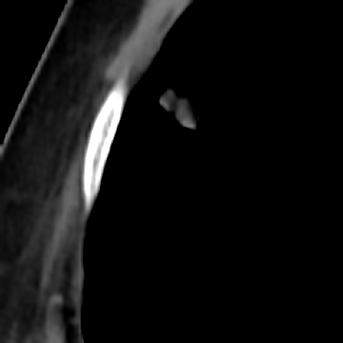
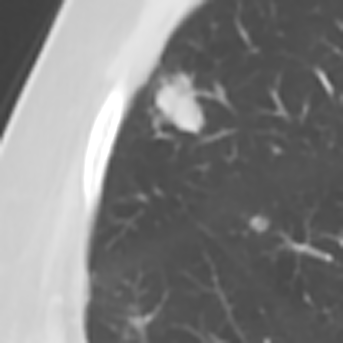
Chest CT, transverse slice, magnified, mediastinal window, then lung window.
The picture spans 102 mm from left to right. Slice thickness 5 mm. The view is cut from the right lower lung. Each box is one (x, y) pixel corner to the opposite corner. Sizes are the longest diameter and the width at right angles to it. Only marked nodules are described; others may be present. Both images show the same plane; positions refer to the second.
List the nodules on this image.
There are two pulmonary nodules on this slice. (1) Pulmonary nodule, 20 by 15 mm, in the lower zone of the right lung, subpleural, within (152, 69) to (203, 134). (2) 6 mm pulmonary nodule in the right lung, within (251, 218) to (269, 232).